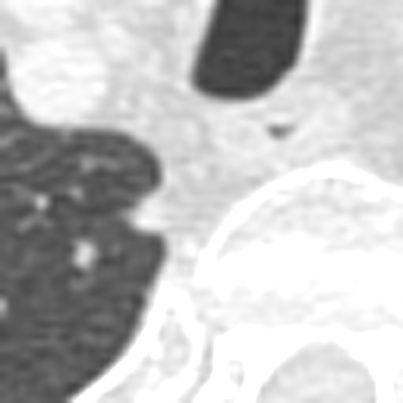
Chest CT, series of three enlarged axial images, cranial to caudal, lung window settings.
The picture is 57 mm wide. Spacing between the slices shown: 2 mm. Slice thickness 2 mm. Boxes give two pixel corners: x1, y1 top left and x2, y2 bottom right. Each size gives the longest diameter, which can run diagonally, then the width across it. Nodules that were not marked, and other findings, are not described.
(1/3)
Solid nodule in the lung, about 0.5 x 0.4 cm. Its bounding box is x1=141 y1=197 x2=169 y2=232.
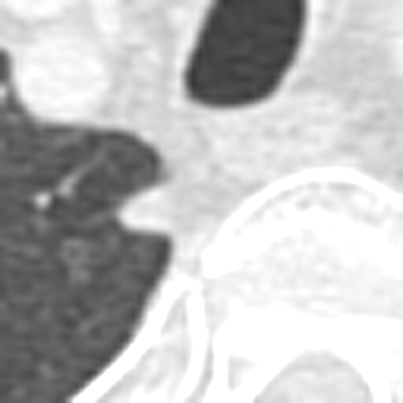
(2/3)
Solid nodule in the lung, abutting the mediastinal or hilar structures, about 0.7 x 0.6 cm. It lies within x1=132 y1=189 x2=175 y2=232.
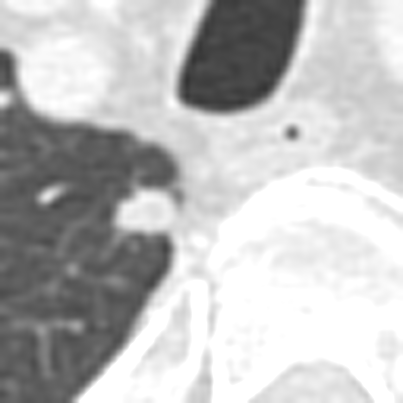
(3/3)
There is an ovoid solid nodule in the lung, against the mediastinum or hilum, measuring about 0.8 x 0.5 cm. It is of uniform soft-tissue density and hides the vessels within it. Position: x1=122 y1=195 x2=175 y2=226.
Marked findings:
Solid nodule in the lung, up to 0.8 cm on these images.